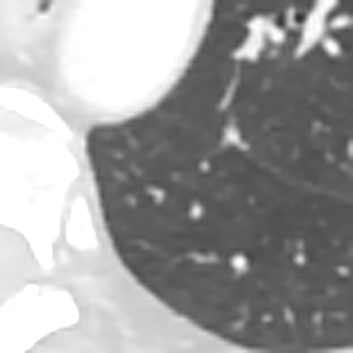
Chest CT, magnified axial slice, lung window.
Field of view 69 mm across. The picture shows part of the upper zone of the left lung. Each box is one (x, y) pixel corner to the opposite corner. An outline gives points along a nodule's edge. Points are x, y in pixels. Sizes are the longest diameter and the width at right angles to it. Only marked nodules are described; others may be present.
Findings: This slice shows two pulmonary nodules. (1) 0.6 x 0.4 cm lung nodule in the left upper zone, surrounded by aerated lung, outline 229,127 227,147 240,153 248,144 239,137 237,127. (2) 0.6 x 0.3 cm solid lesion in the left lung, within (237, 36) to (261, 58).
Conclusion: Two pulmonary nodules, the largest 0.6 cm on this slice.